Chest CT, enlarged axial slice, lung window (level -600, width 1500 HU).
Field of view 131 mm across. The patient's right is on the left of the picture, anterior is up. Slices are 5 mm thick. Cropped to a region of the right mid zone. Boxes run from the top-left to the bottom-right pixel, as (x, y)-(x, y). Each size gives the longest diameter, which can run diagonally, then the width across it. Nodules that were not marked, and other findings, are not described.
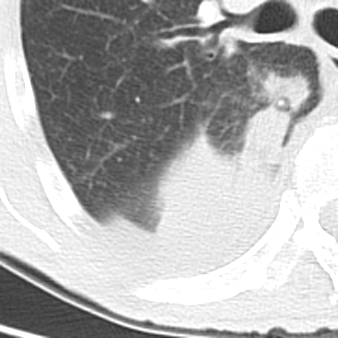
- Findings: There is a solid mass in the right mid zone, measuring about 68 x 41 mm.
- Position: It lies within (156, 110)-(288, 263).
- Impression: 68 mm solid mass in the mid zone of the right lung.